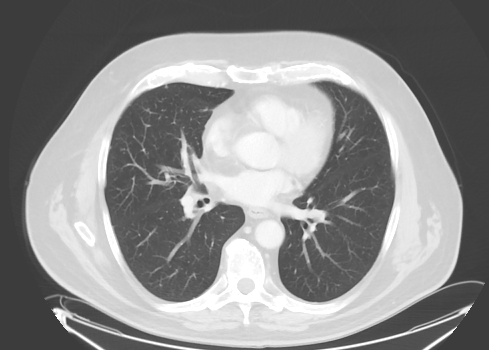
Chest CT, axial image, lung window (level -600, width 1600 HU).
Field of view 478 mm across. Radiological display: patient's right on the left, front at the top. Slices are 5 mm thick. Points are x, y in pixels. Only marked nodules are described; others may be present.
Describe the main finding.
A pulmonary nodule is seen in the right lung, anteriorly, abutting the pleura; it measures about 0.4 x 0.4 cm on this slice.
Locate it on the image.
Location on the image: (166, 87).